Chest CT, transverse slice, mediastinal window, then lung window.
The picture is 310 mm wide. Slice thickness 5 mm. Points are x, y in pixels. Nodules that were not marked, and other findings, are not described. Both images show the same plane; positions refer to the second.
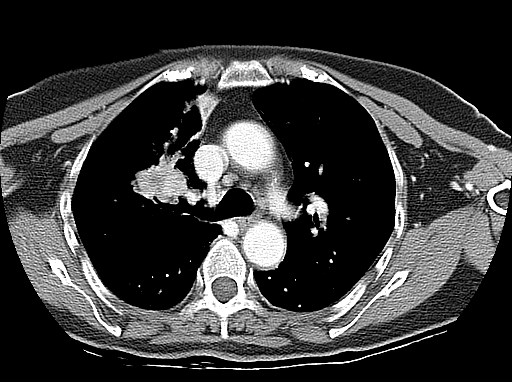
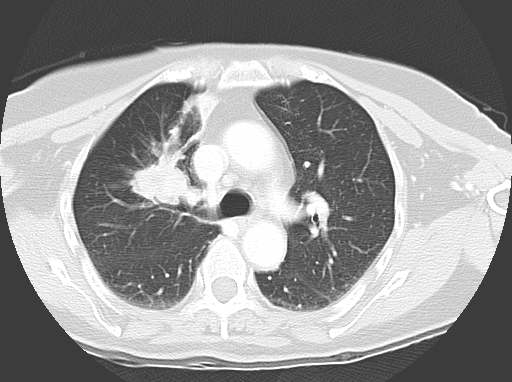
Findings: There is a solid mass in the right lung, measuring about 3.3 x 2.4 cm. It is dense throughout, with no ground-glass part. It is of soft-tissue attenuation, about 110 HU. It lies at (167, 183).
IMPRESSION: Right lung: solid mass, 3.3 cm.